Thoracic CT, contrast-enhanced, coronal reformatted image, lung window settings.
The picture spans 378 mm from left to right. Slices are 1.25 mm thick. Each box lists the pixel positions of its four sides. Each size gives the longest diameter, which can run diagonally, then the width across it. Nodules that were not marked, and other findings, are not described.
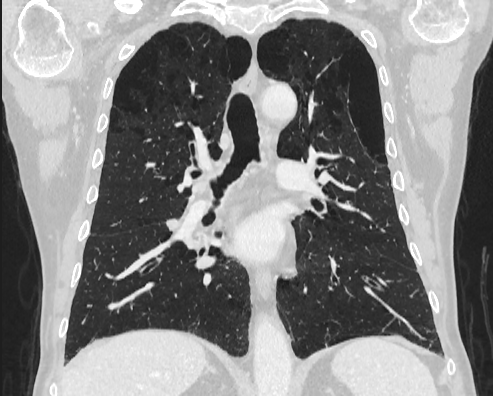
There is a solid lesion in the mid zone of the right lung, measuring about 10 x 9 mm. It is of uniform soft-tissue density and hides the vessels within it. Position: left=167, top=218, right=178, bottom=229.